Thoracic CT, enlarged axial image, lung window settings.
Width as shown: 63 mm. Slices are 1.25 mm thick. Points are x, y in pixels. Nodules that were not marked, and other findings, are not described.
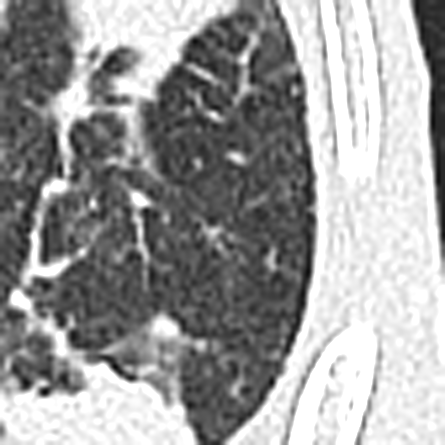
On this image: There is a nodule in the lung, measuring about 5 by 3 mm. Location on the image: (163, 329).